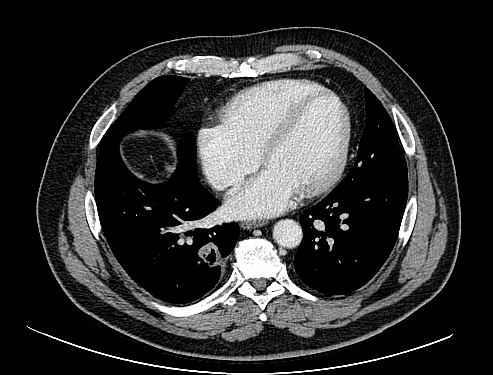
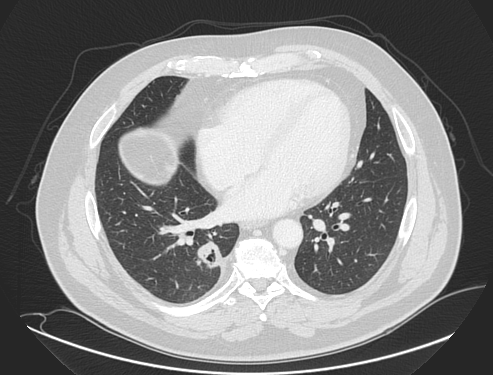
CT of the chest, contrast-enhanced, axial slice, shown in a soft-tissue window and a lung window.
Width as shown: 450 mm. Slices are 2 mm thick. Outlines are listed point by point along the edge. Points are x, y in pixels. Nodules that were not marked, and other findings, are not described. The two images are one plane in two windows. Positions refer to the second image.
Solid lung nodule in the right lung, posteriorly, about 26 by 24 mm. A small air space lies inside it, an air bronchogram or a cavity. Its edge follows 209,241 199,248 197,252 197,256 207,266 207,268 212,269 215,267 218,267 220,265 223,257 221,255 216,244 212,241.